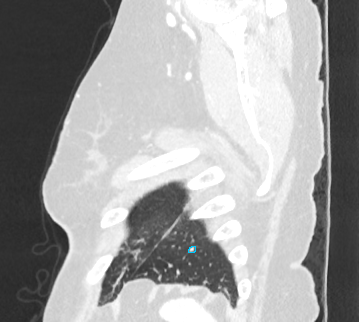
Chest CT with intravenous contrast, sagittal reconstruction, lung window (level -550, width 1400 HU).
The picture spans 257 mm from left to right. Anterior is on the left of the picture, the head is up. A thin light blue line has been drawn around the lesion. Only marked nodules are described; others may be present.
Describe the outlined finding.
There is a nodule in the basal lung, measuring about 0.5 x 0.3 cm.